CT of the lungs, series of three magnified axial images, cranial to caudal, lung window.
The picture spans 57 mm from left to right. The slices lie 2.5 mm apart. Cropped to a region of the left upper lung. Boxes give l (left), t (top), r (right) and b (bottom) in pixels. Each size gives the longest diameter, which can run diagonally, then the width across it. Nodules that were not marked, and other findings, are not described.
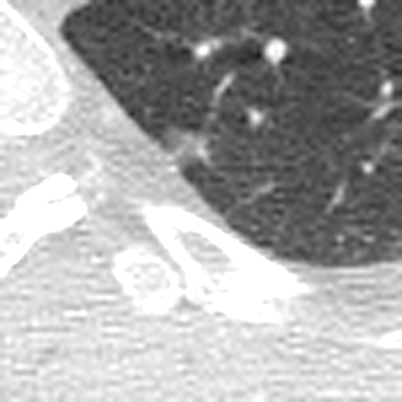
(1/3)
Subsolid pulmonary nodule in the left upper zone, about 8 by 6 mm. Location on the image: l=166, t=129, r=218, b=165.
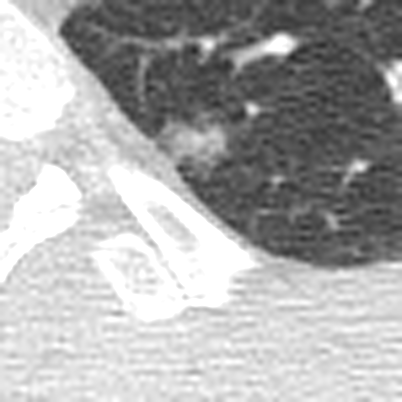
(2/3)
This slice shows a subsolid pulmonary nodule of about 11 by 6 mm in the left upper zone. Position: l=156, t=118, r=229, b=160.
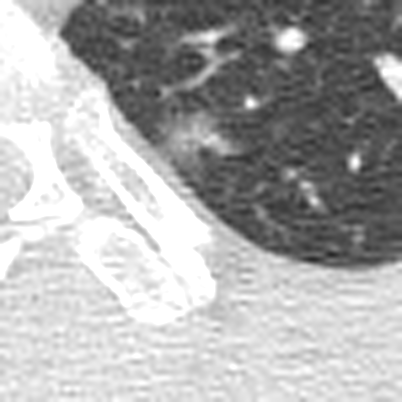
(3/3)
A subsolid pulmonary nodule is seen in the left upper zone; it measures about 12 by 9 mm on this slice. It is mainly of ground-glass density. Position: l=150, t=118, r=235, b=174.
Summary: Subsolid pulmonary nodule in the upper zone of the left lung. It is 12 by 9 mm at its widest and spans 6 mm craniocaudally.